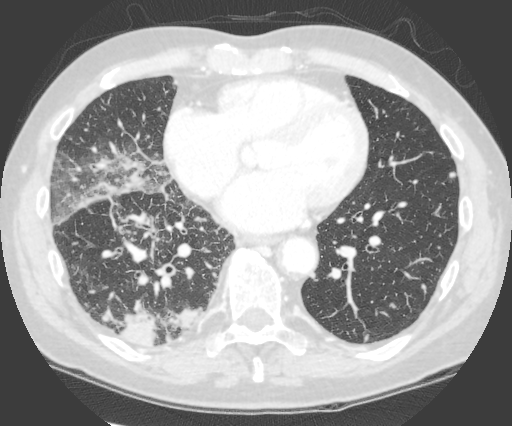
Thoracic CT, axial image, lung window settings.
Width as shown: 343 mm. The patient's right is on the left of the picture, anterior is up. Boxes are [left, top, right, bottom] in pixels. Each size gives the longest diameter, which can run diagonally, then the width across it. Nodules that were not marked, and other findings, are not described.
Solid nodule in the right lower lung, posteriorly, about 15 by 10 mm. It is dense throughout, with no ground-glass part. Position: [179, 309, 197, 327].